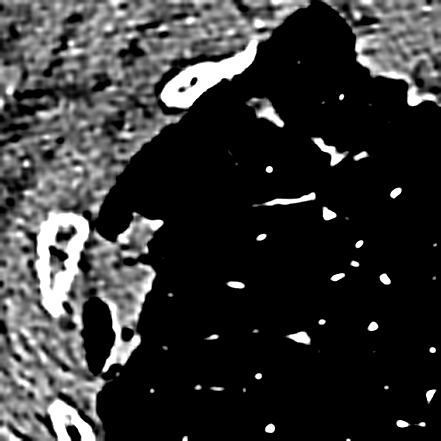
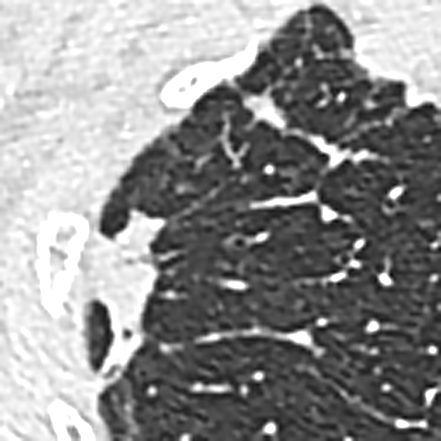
Chest CT, targeted axial slice, mediastinal window, then lung window.
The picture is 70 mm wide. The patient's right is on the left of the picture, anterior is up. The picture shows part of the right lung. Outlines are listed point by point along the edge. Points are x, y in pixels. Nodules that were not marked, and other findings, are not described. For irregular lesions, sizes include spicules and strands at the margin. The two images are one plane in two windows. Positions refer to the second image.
Description: This slice shows at least two nodules. (1) 30 x 12 mm irregular nodule or cluster of touching nodules in the right lung, outline 138,208 113,239 94,237 87,265 87,300 107,313 111,328 97,381 102,391 116,388 141,349 145,314 159,281 152,241 166,219. (2) Solid lung nodule, 8 x 4 mm, in the right lung, outline 251,94 247,109 282,131 287,119 270,96.
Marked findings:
Multiple pulmonary nodules, up to 30 mm here.